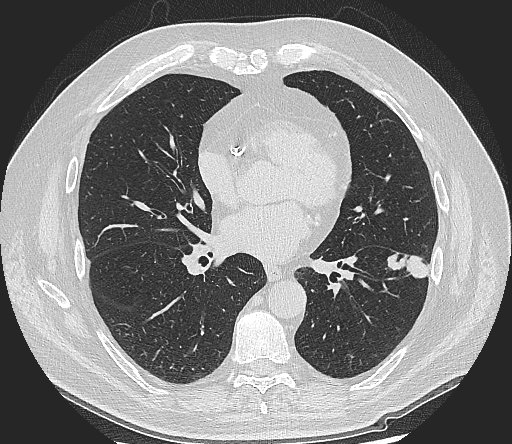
Thoracic CT, transverse slice, lung window settings.
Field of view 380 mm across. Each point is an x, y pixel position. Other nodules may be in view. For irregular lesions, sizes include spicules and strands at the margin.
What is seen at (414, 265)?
Solid mass in the left lung, about 33 by 17 mm.